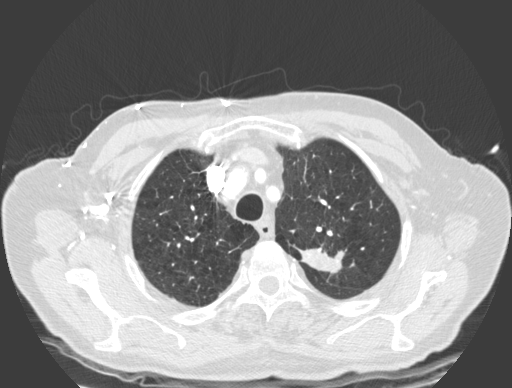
CT of the chest, contrast-enhanced, axial image, lung window settings.
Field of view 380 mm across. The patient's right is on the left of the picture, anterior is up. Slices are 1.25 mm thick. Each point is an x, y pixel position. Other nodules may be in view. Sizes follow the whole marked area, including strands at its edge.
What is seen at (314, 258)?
Solid mass in the left lung, posterior, about 33 x 19 mm.